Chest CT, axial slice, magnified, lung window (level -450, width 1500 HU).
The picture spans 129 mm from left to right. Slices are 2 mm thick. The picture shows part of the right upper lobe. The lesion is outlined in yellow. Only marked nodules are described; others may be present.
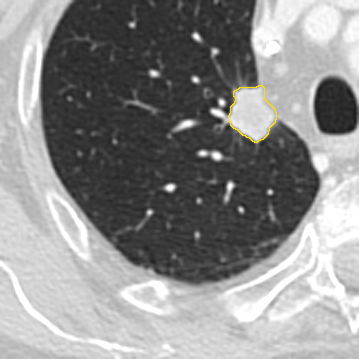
- Findings: Solid nodule in the right upper lobe, against the mediastinum or hilum, about 19 x 16 mm.
- Impression: 19 mm solid nodule in the right upper lobe.